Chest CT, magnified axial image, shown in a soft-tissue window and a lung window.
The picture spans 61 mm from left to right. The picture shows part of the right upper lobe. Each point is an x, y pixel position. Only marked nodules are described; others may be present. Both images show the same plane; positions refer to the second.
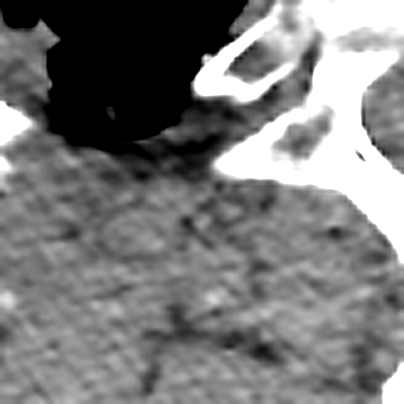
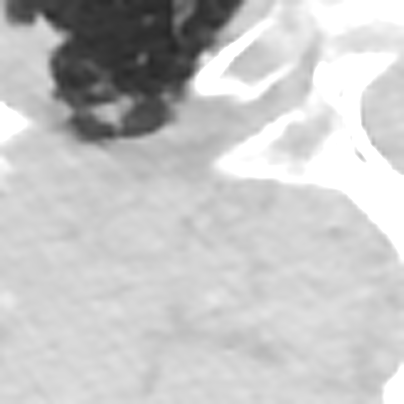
Nodule in the right upper lobe, about 6 by 4 mm. It lies at (113, 114).